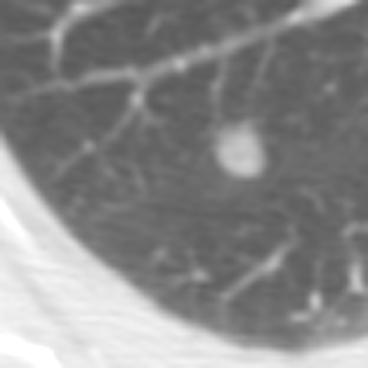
Thoracic CT, axial image, magnified, lung window.
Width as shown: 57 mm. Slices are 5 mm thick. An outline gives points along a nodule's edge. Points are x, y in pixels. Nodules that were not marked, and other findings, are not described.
FINDINGS: A round solid nodule is seen in the lung, surrounded by aerated lung; it measures about 9 mm on this slice. Outline: 233,128 217,145 222,167 243,178 261,178 268,170 267,143 252,128.